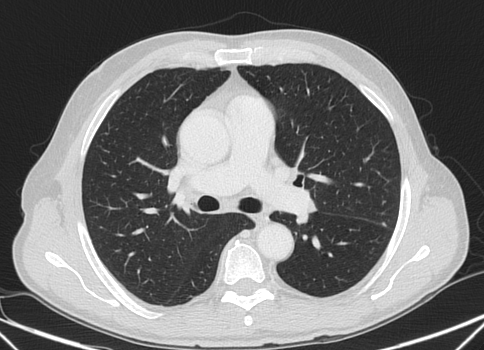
CT of the lungs with intravenous contrast, axial slice, lung window.
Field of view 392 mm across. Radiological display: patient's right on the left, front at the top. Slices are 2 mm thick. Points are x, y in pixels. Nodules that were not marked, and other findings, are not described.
- Findings: There is a nodule in the left mid lung, peripheral, measuring about 0.5 x 0.3 cm.
- Position: (383, 224).
- Impression: Left mid lung: nodule, 0.4 cm in average diameter.